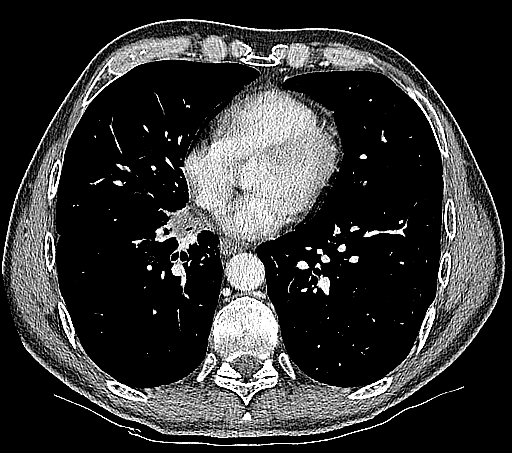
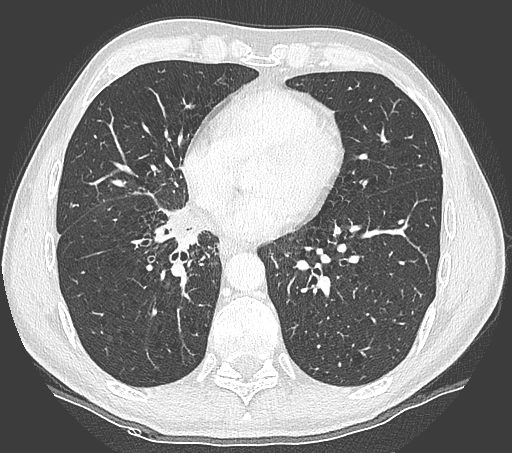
Chest CT, axial slice, mediastinal window, then lung window.
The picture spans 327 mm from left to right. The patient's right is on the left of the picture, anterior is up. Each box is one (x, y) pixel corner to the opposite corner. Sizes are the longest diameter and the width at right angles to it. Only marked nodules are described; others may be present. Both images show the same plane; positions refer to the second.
Findings: There is a solid mass in the right lung, measuring about 32 by 31 mm. It is of soft-tissue attenuation, about 70 HU. It lies within (166, 203) to (213, 252).
Conclusion: Right lung: solid mass, 32 mm. A lung mass over 3 cm is treated as cancer until proven otherwise and usually needs PET/CT and tissue sampling.